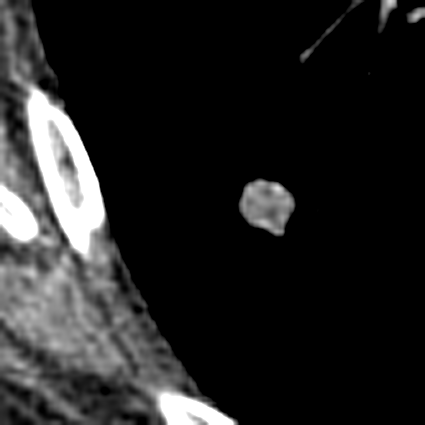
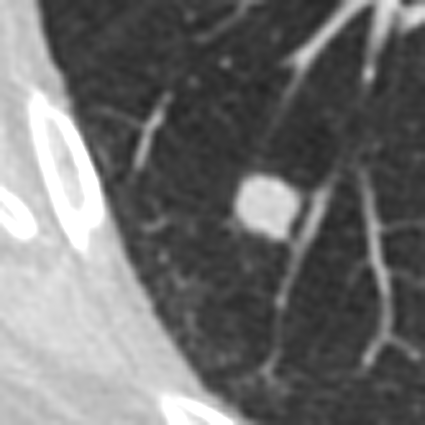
Chest CT, several views of one nodule.
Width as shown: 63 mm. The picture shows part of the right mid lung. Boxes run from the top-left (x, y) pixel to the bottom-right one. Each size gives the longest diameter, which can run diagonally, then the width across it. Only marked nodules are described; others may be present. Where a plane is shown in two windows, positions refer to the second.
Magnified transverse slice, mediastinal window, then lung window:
This slice shows a round solid nodule of about 1.1 x 1.1 cm in the right mid zone, surrounded by aerated lung. Its bounding box is (236, 174) to (306, 245).
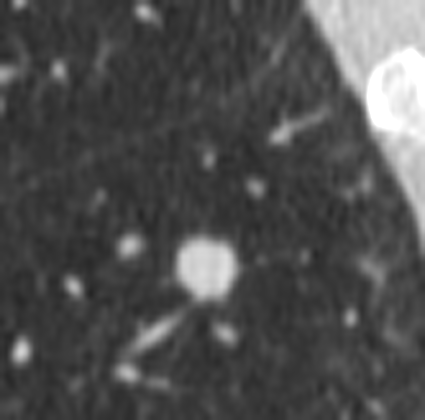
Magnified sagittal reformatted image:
A round solid nodule is seen in the right mid zone; it measures about 1.2 x 1.0 cm on this plane. Location on the image: (177, 237) to (240, 304).
IMPRESSION: Solid nodule in the mid zone of the right lung. It has a volume of about 560 mm³ and a craniocaudal extent of 10 mm.